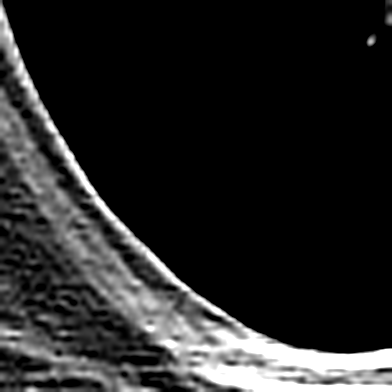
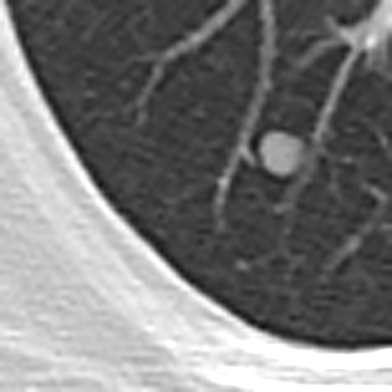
Chest CT, enlarged axial image, mediastinal window, then lung window.
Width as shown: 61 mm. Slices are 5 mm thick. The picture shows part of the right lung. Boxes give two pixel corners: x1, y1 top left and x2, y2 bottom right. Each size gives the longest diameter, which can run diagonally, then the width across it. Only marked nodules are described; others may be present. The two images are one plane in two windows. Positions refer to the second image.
On this image: Rounded nodule in the right lung, away from the chest wall, about 7 mm. Location on the image: x1=265 y1=132 x2=304 y2=177.
IMPRESSION: Right lung: nodule, 7 mm in average diameter.